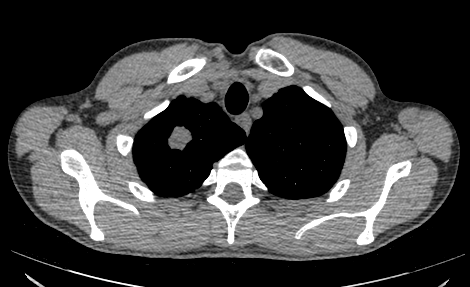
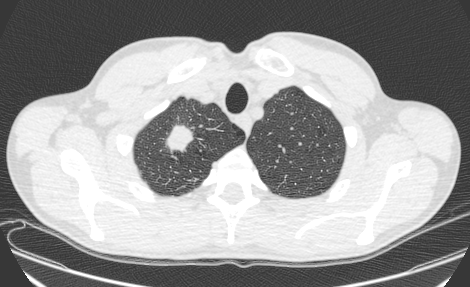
Thoracic CT, axial slice, shown in a soft-tissue window and a lung window.
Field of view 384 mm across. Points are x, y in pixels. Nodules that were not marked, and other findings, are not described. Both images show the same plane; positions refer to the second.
On this image: This slice shows a solid nodule of about 2.5 x 2.4 cm in the right lung. It is dense throughout, with no ground-glass part. Position: (180, 137).
IMPRESSION: 2.5 cm solid nodule in the right lung.